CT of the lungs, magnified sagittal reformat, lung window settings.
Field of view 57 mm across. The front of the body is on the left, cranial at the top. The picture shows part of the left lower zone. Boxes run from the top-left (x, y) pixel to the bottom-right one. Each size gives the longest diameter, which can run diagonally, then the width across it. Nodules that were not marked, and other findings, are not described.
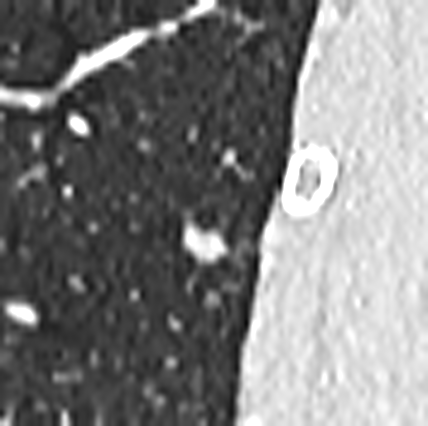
- Findings: This plane shows a solid nodule of about 6 by 4 mm in the left lower zone.
- Appearance: It is dense throughout, with no ground-glass part.
- Position: (186, 232) to (228, 265).